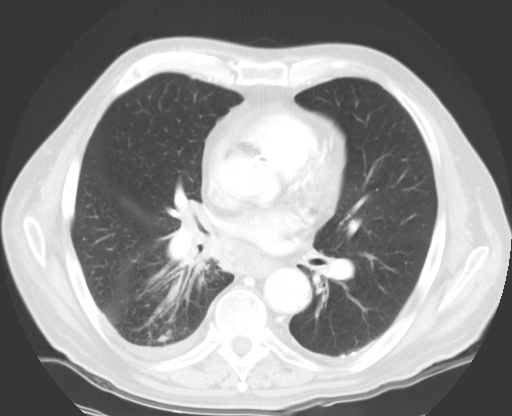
Thoracic CT, contrast-enhanced, axial image, lung window settings.
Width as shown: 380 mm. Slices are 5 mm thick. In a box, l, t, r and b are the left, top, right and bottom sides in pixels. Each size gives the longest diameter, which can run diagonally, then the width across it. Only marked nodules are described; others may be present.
Description: This slice shows a solid nodule of about 9 by 6 mm in the right lung, posteriorly. Location on the image: l=157, t=335, r=168, b=342.
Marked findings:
9 mm solid nodule in the right lung.